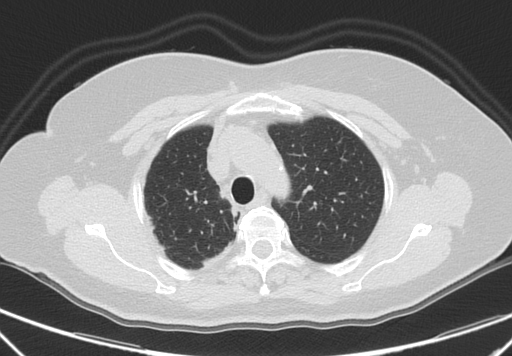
Thoracic CT, series of four axial images, cranial to caudal, lung window.
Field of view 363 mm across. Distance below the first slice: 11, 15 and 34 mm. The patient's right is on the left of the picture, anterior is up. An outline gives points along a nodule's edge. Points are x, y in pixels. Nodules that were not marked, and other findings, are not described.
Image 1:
No nodule is marked on this slice.
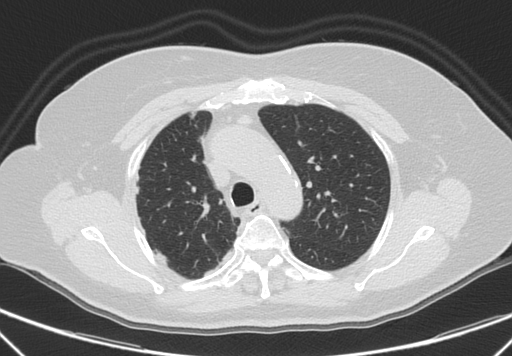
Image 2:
No nodule is recorded at this level.
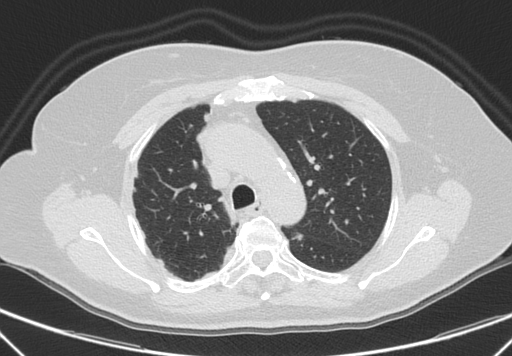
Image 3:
A solid nodule is seen in the left upper zone, posterior; it measures about 0.9 x 0.6 cm on this slice. Its outline runs through (303, 235) (297, 232) (299, 235) (292, 239) (298, 237) (300, 240) (300, 238).
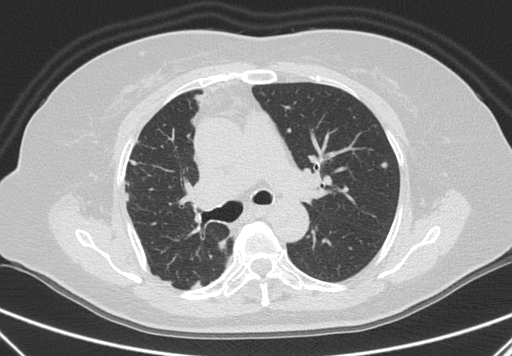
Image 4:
Nodule in the left lung, close to the pleura, about 0.4 x 0.4 cm. It lies about 6 mm from the chest wall pleura. Location on the image: (384, 165).
Conclusion: Two nodules are seen on these slices in the left lung.